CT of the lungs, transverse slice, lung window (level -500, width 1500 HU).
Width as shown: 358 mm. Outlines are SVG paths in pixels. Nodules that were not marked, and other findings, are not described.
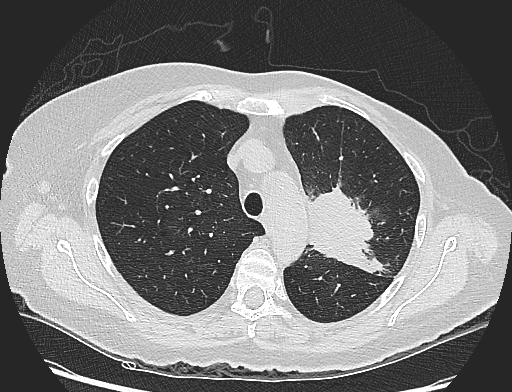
Description: Solid mass in the left upper lobe, about 71 x 46 mm. It is dense throughout, with no ground-glass part. Its edge follows M308 201L311 249L369 272L383 268L363 256L361 249L369 250L363 239L373 232L367 217L360 215L365 211L358 205L355 211L337 184L332 192Z.
IMPRESSION: Solid mass in the left upper lobe, 71 mm.